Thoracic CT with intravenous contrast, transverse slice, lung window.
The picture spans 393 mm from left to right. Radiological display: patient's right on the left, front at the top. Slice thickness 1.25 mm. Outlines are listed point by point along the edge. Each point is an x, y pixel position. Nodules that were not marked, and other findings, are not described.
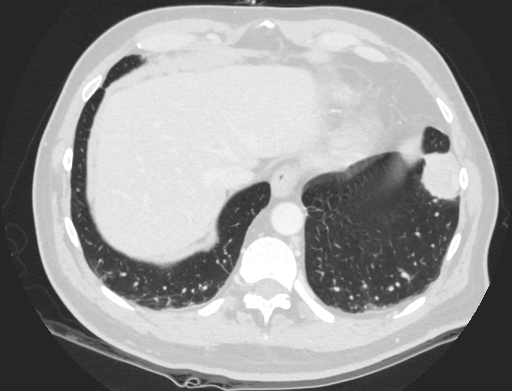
This slice shows a solid mass of about 3.7 x 2.9 cm in the basal zone of the left lung, anteriorly. Outline: 451,152 448,153 444,158 440,158 432,161 426,166 424,172 424,180 428,189 433,195 440,198 454,197 458,189 458,173 460,167 455,156.